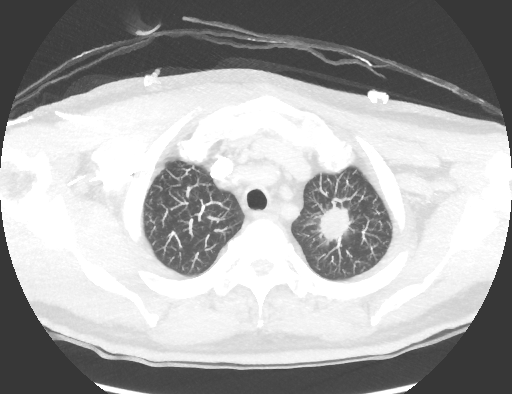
Thoracic CT with intravenous contrast, axial maximum intensity projection, 11 mm slab, lung window settings.
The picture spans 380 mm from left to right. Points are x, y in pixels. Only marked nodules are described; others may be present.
{"findings": "Solid mass in the apical zone of the left lung, about 29 x 24 mm.", "position": "It lies at (335, 223)."}